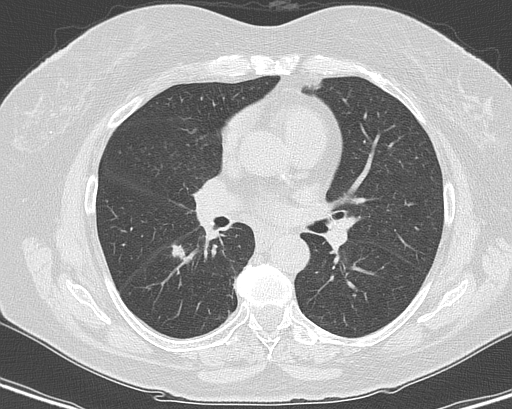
CT of the lungs, transverse slice, lung window.
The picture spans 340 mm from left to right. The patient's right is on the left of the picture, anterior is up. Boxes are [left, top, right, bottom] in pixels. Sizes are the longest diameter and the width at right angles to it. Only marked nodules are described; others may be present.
On this image: Solid nodule in the right mid lung, away from the chest wall, about 1.2 x 0.9 cm. It is dense throughout, with no ground-glass part. Position: [172, 245, 185, 259].